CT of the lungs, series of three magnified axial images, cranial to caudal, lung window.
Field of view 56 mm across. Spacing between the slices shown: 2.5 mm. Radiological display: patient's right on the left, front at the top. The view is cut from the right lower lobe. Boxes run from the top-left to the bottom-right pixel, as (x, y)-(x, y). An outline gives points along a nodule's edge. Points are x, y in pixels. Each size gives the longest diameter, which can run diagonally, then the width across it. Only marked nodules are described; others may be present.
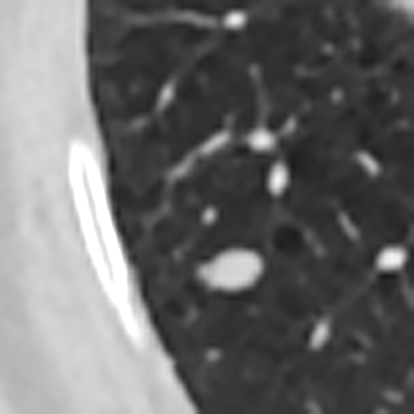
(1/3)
This slice shows a solid lung nodule of about 0.5 x 0.3 cm in the right lower lobe. This slice passes near its upper edge. Position: (218, 261)-(255, 282).
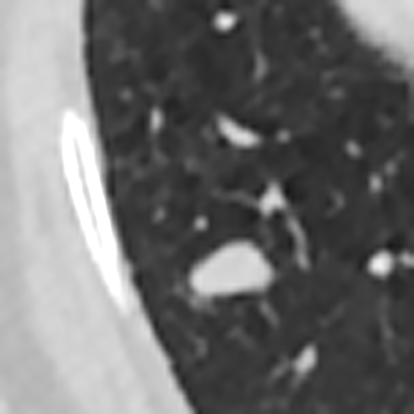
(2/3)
About 0.9 x 0.6 cm here. It is dense throughout, with no ground-glass part. Its edge follows (266, 265) (252, 251) (237, 251) (202, 285) (210, 293) (241, 293) (265, 280).
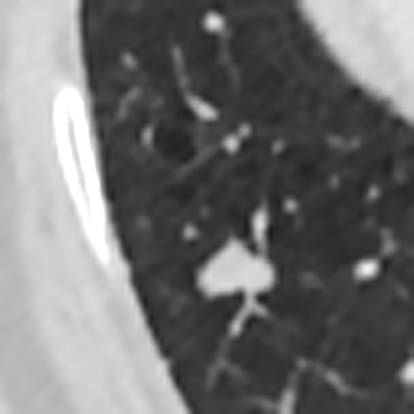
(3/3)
About 0.9 x 0.6 cm here. Outline: (207, 276) (216, 293) (257, 293) (271, 280) (266, 269) (236, 251) (220, 257).
Impression: Solid lung nodule in the right lower lobe, up to 0.9 cm on these images.